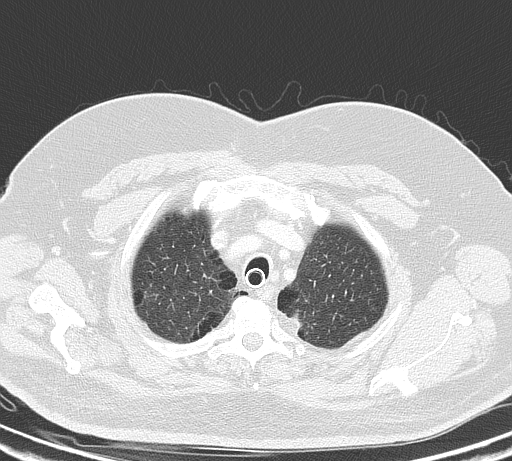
Thoracic CT with intravenous contrast, axial image, lung window (level -600, width 1500 HU).
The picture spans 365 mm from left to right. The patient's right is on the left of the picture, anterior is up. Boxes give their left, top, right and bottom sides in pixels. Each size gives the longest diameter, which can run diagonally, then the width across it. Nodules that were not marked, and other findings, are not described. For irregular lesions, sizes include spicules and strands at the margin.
On this image: A solid pulmonary nodule is seen in the left apical zone, posteriorly; it measures about 2.1 x 1.3 cm on this slice. Location on the image: left=278, top=311, right=300, bottom=334.